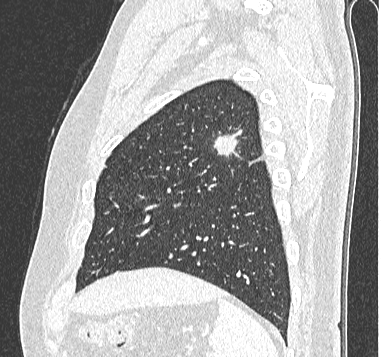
CT of the chest, contrast-enhanced, sagittal reformat, lung window settings.
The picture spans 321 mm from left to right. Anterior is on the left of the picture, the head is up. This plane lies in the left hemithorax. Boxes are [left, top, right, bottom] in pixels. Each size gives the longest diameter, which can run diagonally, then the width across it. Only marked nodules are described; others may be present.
FINDINGS: Lobulated or irregular solid nodule in the left mid lung, about 28 by 18 mm. It is dense throughout, with no ground-glass part. Location on the image: [215, 129, 242, 155].
Conclusion: Solid nodule in the left mid zone, 28 mm.